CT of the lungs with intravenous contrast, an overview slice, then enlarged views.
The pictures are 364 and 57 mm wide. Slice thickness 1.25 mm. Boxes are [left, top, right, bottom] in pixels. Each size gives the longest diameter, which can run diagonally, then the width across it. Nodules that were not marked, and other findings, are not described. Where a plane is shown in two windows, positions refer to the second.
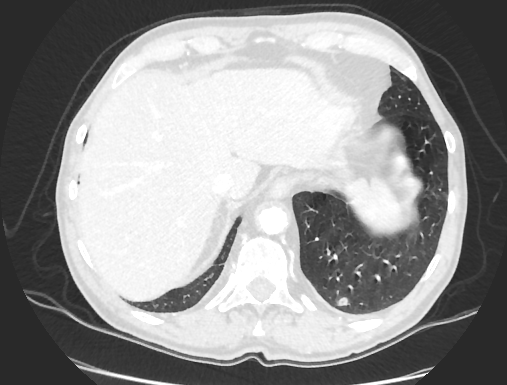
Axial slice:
Rounded solid nodule in the left basal zone, posteriorly, peripheral, about 0.7 x 0.7 cm. Its bounding box is [339, 298, 348, 306].
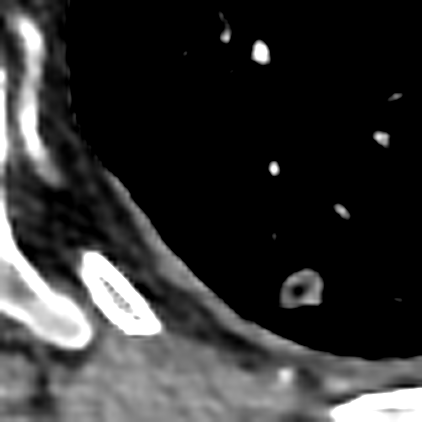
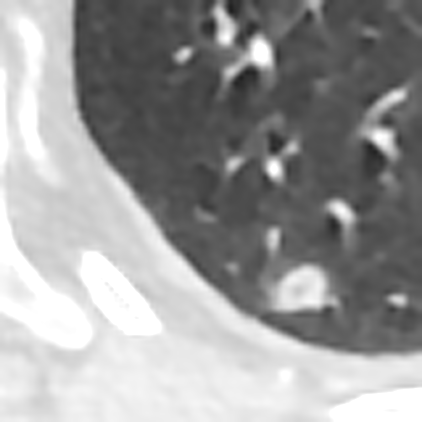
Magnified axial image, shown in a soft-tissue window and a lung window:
About 0.7 x 0.7 cm here. It lies about 2 mm from the chest wall pleura. Position: [280, 269, 331, 315].
IMPRESSION: Solid nodule in the left basal lung, up to 0.7 cm on these images.